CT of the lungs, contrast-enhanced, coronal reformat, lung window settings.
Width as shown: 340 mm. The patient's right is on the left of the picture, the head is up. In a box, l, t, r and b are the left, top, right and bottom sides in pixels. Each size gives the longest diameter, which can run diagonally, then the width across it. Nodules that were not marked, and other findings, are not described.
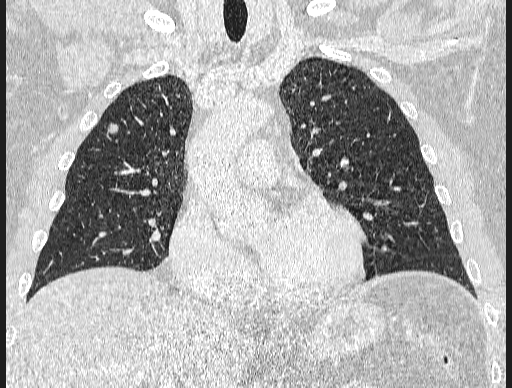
On this image: A solid nodule is seen in the right upper lung; it measures about 0.9 x 0.7 cm on this plane. It lies within l=109, t=122, r=117, b=133.
Summary: Solid nodule in the upper zone of the right lung, 0.9 cm.